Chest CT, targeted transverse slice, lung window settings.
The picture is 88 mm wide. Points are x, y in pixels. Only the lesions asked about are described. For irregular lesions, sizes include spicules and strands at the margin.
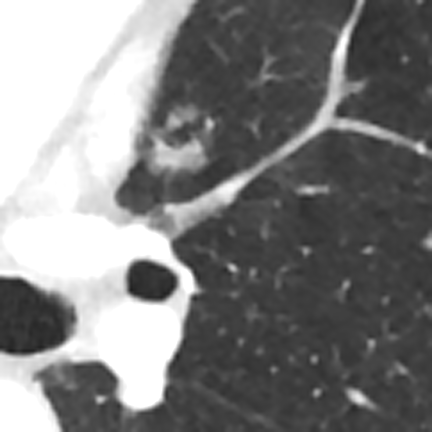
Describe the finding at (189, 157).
Irregular nodule or cluster of touching nodules in the lung, against the mediastinum or hilum, about 1.5 x 1.3 cm. It is mainly of ground-glass density.